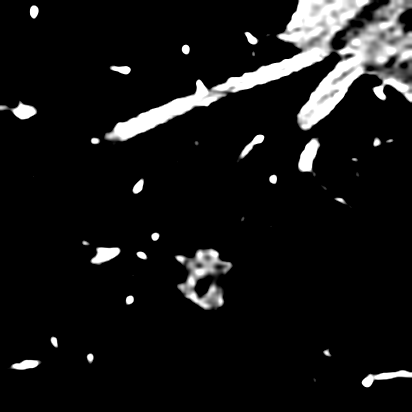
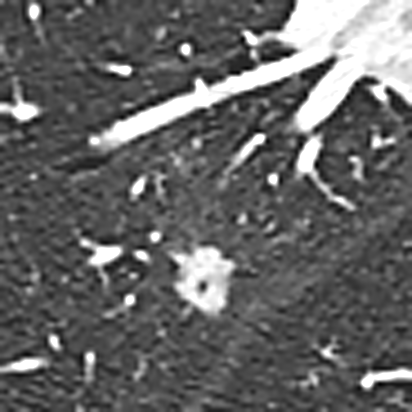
Chest CT, targeted transverse slice, mediastinal window, then lung window.
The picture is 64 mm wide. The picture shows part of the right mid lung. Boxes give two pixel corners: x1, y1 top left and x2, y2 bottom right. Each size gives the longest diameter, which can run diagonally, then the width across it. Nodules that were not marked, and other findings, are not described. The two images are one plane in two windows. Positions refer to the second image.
- Findings: This slice shows a solid lung nodule of about 10 by 10 mm in the right mid zone, surrounded by aerated lung.
- Appearance: It is dense throughout, with no ground-glass part. On the soft-tissue window it remains visible, about 50 HU.
- Position: x1=176 y1=251 x2=236 y2=312.
- Impression: Solid lung nodule in the mid zone of the right lung, 10 mm.